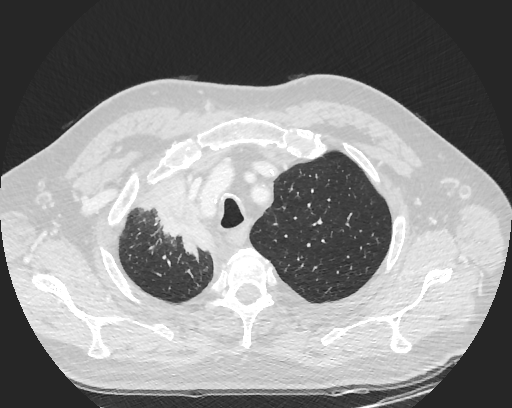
CT of the lungs, contrast-enhanced, whole-chest slice followed by magnified views.
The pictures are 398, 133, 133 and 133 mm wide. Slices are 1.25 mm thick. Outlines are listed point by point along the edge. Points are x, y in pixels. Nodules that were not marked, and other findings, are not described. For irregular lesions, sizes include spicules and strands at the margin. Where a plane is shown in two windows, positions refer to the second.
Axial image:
Lobulated or irregular solid lung mass in the right upper lobe, anterior, about 73 x 50 mm. Its outline runs through (181, 172) (136, 201) (132, 209) (138, 208) (144, 212) (153, 211) (163, 233) (172, 238) (179, 237) (185, 252) (198, 260) (199, 250) (212, 255) (212, 239) (187, 205) (185, 179).
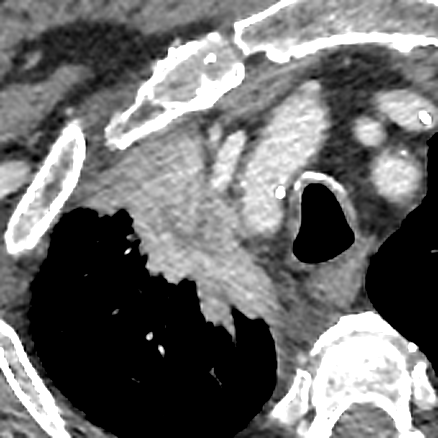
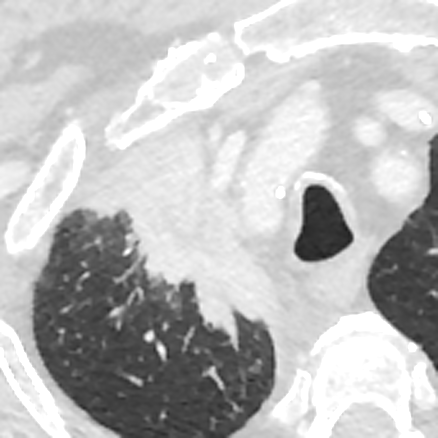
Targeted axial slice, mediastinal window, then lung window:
About 73 x 50 mm here. On the soft-tissue window it remains visible, about 90 HU. Outline: (192, 119) (78, 192) (68, 214) (122, 220) (146, 275) (169, 288) (188, 286) (203, 324) (236, 345) (239, 320) (273, 331) (273, 290) (209, 203) (204, 137).
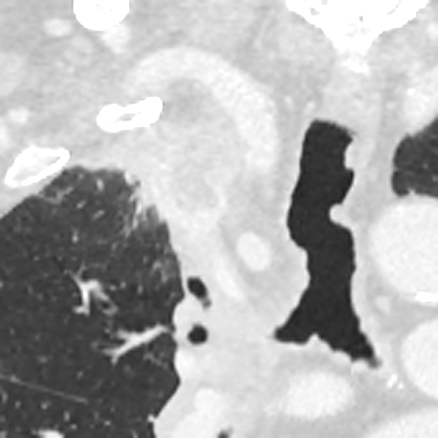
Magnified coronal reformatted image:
It measures about 54 x 38 mm on this plane. Its outline runs through (83, 162) (128, 174) (134, 202) (152, 208) (204, 279) (217, 259) (229, 262) (223, 223) (248, 209) (249, 186) (233, 182) (240, 152) (196, 146) (219, 136) (142, 135).
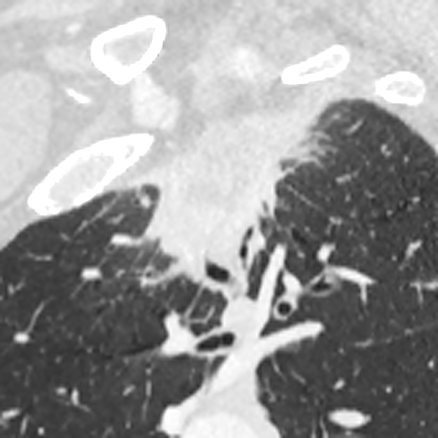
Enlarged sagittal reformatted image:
About 66 x 40 mm here. Its outline runs through (321, 109) (260, 112) (247, 135) (220, 135) (221, 148) (131, 178) (159, 188) (146, 235) (175, 265) (234, 265).
Impression: Solid lung mass in the right upper lobe. It is 73 x 50 mm at its widest and spans 52 mm craniocaudally.